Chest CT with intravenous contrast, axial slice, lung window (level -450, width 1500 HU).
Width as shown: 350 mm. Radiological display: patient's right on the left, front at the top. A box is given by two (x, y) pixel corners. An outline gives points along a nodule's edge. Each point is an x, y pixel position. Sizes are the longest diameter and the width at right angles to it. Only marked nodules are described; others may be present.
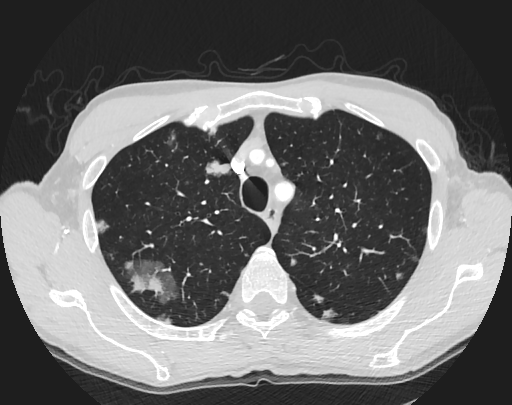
Eight lesions are seen on this slice. (1) Part-solid mass, 4.4 x 2.9 cm, in the right upper lung, posterior, outline (124, 264) (123, 269) (130, 283) (131, 294) (137, 291) (151, 290) (163, 304) (167, 304) (179, 296) (179, 290) (174, 278) (162, 263) (148, 259) (136, 259). (2) Nodule, 1.2 x 0.7 cm, in the upper zone of the right lung, posteriorly, outline (155, 318) (166, 323) (171, 323) (169, 321) (168, 316) (165, 316) (165, 313) (162, 313). (3) 0.8 x 0.7 cm nodule in the right upper zone, anterior, within (208, 126)-(217, 136). (4) 1.9 x 1.2 cm nodule in the right upper lung, anterior, surrounded by aerated lung, outline (205, 168) (205, 172) (215, 176) (220, 176) (222, 174) (231, 174) (230, 163) (220, 164) (217, 161) (208, 162). (5) 0.6 x 0.4 cm nodule in the left upper lung, at (293, 262). (6) 0.9 x 0.6 cm nodule in the left upper zone, posterior, within (313, 293)-(324, 303). (7) Nodule, 1.2 x 0.8 cm, in the upper zone of the left lung, posteriorly, outline (338, 314) (332, 309) (329, 309) (323, 312) (321, 318) (326, 321) (330, 321). (8) 0.6 x 0.6 cm nodule in the left upper lung, posterior, peripheral, within (395, 272)-(402, 279).